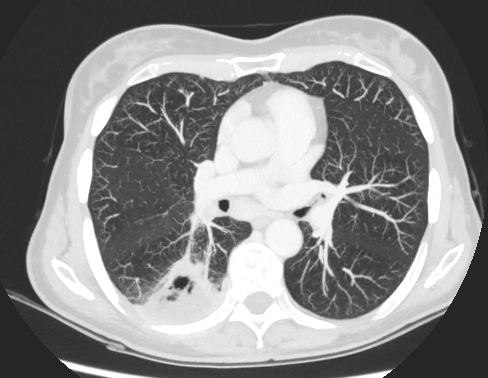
CT of the chest, contrast-enhanced, axial MIP over 9 mm, lung window settings.
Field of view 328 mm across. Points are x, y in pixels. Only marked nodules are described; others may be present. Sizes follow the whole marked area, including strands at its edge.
Irregularly shaped cavitating mass in the right mid zone, posteriorly, about 70 by 59 mm. It lies at (187, 297).